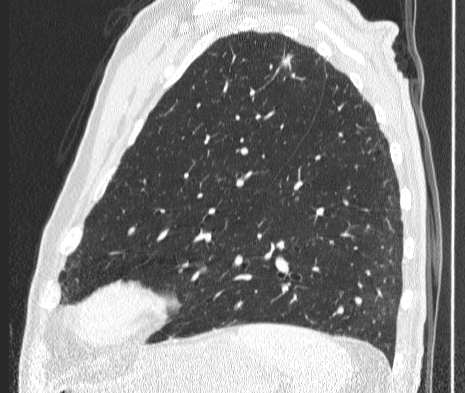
Chest CT, contrast-enhanced, sagittal reconstruction, lung window.
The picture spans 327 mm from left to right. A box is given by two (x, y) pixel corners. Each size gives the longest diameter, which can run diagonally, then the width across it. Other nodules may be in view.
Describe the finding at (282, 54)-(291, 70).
Solid nodule in the lung, posteriorly, about 12 x 8 mm.